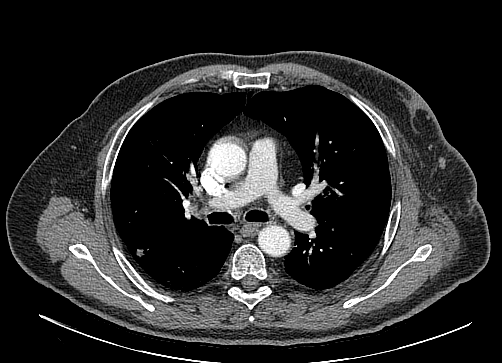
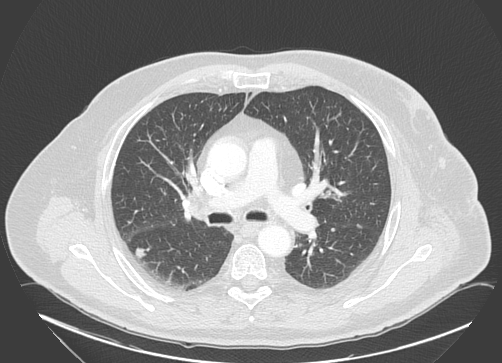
CT of the lungs, axial image, shown in a soft-tissue window and a lung window.
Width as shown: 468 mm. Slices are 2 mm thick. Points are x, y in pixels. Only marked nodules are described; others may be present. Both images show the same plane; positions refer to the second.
This slice shows two pulmonary nodules. (1) 12 x 10 mm solid nodule in the right mid lung, posteriorly, at (140, 253). (2) 4 mm nodule in the left mid zone, at (333, 230).